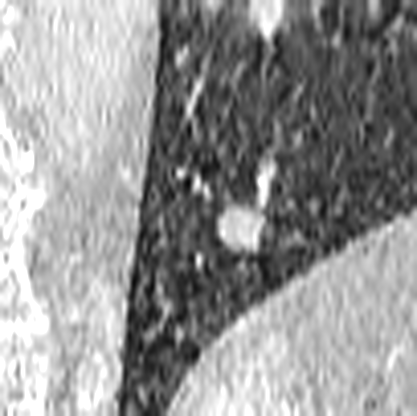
Thoracic CT, targeted coronal reformat, lung window.
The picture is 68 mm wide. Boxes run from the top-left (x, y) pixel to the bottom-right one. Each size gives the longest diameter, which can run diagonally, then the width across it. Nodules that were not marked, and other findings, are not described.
On this image: This plane shows a round solid nodule of about 0.8 x 0.8 cm in the lung. It is of uniform soft-tissue density and hides the vessels within it. It lies within (219, 208) to (266, 253).
IMPRESSION: 0.8 cm solid nodule in the lung.